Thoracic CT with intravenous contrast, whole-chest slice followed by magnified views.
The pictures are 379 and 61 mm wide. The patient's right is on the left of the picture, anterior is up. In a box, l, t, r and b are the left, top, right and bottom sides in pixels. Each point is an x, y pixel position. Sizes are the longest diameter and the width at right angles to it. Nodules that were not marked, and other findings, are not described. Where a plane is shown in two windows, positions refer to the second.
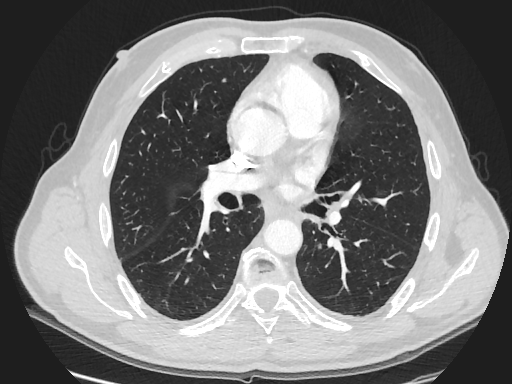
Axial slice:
Nodule in the left mid lung, posterior, away from the chest wall, about 4 mm. Position: (320, 246).
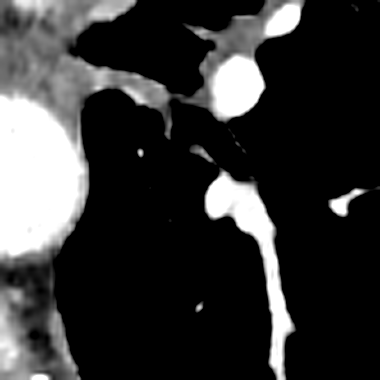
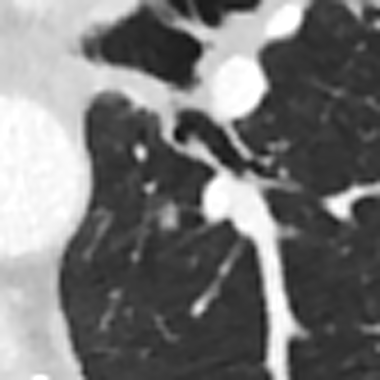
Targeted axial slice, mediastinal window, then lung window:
Nodule in the left mid zone, surrounded by aerated lung, about 4 mm. Position: l=165, t=206, r=180, b=232.
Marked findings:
Nodule in the left mid zone. It measures 4 mm on its widest slice and 2 mm from top to bottom, volume about 22 mm³.